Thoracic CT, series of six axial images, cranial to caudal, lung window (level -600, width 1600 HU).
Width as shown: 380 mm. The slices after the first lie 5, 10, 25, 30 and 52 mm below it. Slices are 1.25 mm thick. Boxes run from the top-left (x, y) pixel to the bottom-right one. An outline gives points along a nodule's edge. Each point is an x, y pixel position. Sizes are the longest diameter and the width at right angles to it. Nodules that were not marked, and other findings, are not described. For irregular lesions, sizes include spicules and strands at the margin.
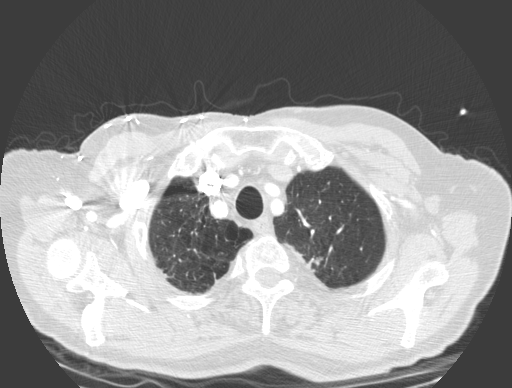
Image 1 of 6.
Solid mass in the left lung, posterior, about 13 by 5 mm. It is larger on the slices below. Outline: 292,250 296,258 302,264 304,262 302,256.
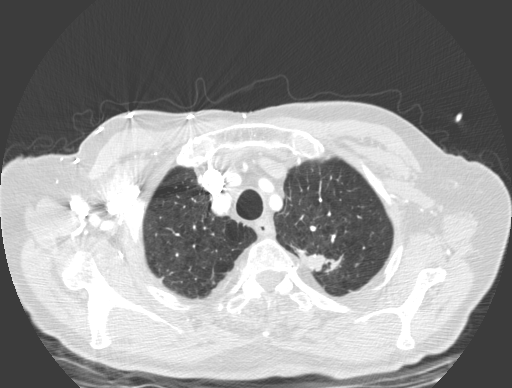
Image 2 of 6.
At this level it is about 19 by 12 mm. It is larger on the slices below. It lies within (300, 253) to (324, 270).
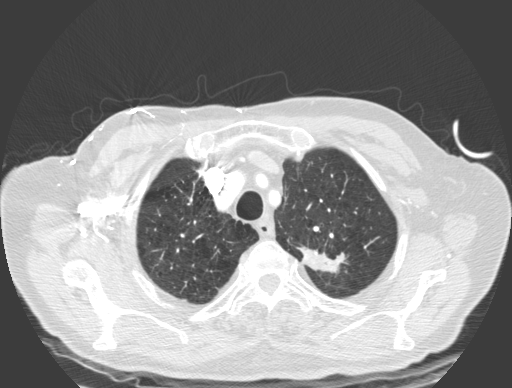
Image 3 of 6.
The mass measures about 35 by 17 mm here. Location on the image: (298, 248) to (343, 271).
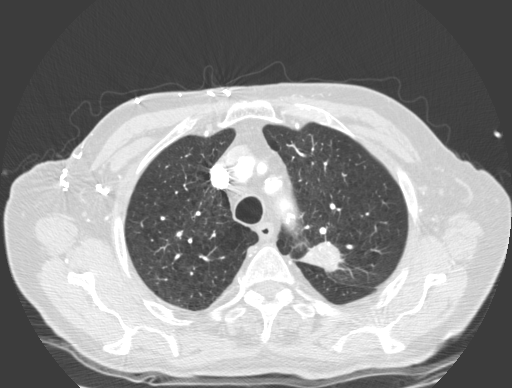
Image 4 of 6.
About 30 by 21 mm here. It is of uniform soft-tissue density and hides the vessels within it. Position: (301, 242) to (341, 270).
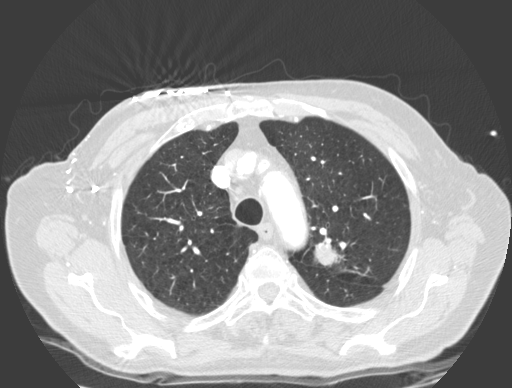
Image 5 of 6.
It measures about 17 by 16 mm on this slice. It is larger on the slices above. It lies within (316, 242) to (336, 264).
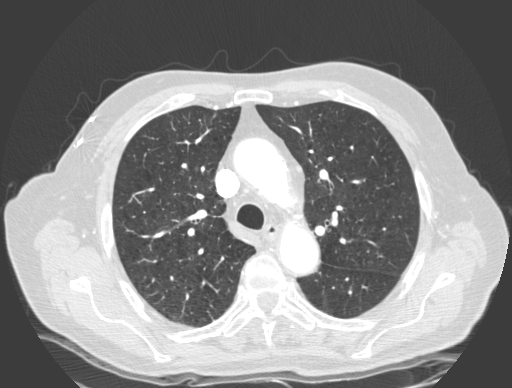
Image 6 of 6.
No nodule is marked on this slice.
IMPRESSION: Solid mass in the left lung, up to 35 mm on these images.